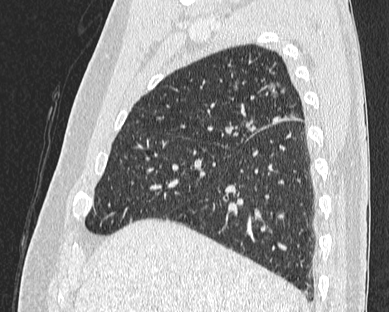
CT of the lungs with intravenous contrast, sagittal reformatted image, lung window.
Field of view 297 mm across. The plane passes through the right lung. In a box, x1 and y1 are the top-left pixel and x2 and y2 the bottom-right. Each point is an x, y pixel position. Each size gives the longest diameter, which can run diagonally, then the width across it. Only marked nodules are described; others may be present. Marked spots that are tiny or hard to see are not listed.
{"findings": "At least three nodules are seen on this plane. (1) 0.6 x 0.5 cm nodule in the right upper zone, posteriorly, within x1=268 y1=84 x2=275 y2=90. (2) Nodule, 0.6 x 0.4 cm, in the right upper lung, posteriorly, within x1=272 y1=92 x2=279 y2=96. (3) Nodule, 0.5 x 0.3 cm, in the right upper lung, posteriorly, at (284, 89)."}